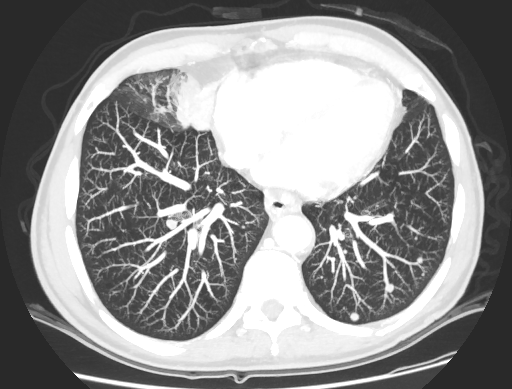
Thoracic CT, 11 mm axial MIP, lung window (level -550, width 1400 HU).
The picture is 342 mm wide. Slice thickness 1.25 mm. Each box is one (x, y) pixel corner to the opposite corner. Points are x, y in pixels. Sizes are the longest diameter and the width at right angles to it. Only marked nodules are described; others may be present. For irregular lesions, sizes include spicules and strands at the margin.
On this image: At least four lesions are seen on this projection. (1) 40 by 35 mm irregular mass or group of merging nodules in the right lung, anterior, within (178, 73) to (219, 129). (2) Pulmonary nodule, 6 mm, in the left lower zone, posterior, within (351, 314) to (358, 321). (3) Solid pulmonary nodule, 6 mm, in the left lower zone, posteriorly, within (386, 285) to (394, 292). (4) Pulmonary nodule, 3 mm, in the left lower lung, posteriorly, at (420, 260).
Summary: Multiple pulmonary lesions in both lungs, up to 40 mm here.